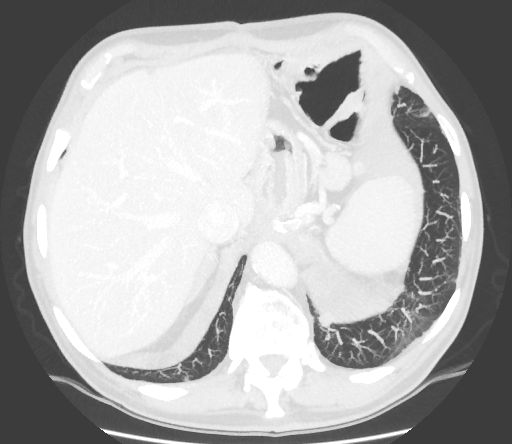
Chest CT with intravenous contrast, 9 mm axial MIP, lung window settings.
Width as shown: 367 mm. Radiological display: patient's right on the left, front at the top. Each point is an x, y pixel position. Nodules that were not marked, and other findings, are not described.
This projection shows a solid nodule of about 1.7 x 1.4 cm in the left lower lobe, posteriorly. Position: (327, 318).